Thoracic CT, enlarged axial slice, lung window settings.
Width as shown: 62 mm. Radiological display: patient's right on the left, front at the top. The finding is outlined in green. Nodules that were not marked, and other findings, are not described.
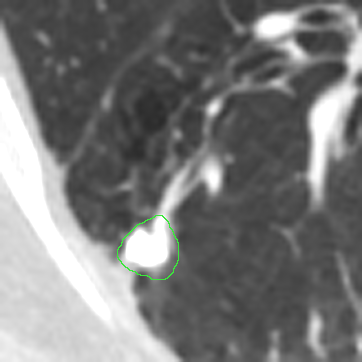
Description: A nodule is seen in the lung; it measures about 1.0 x 1.0 cm on this slice.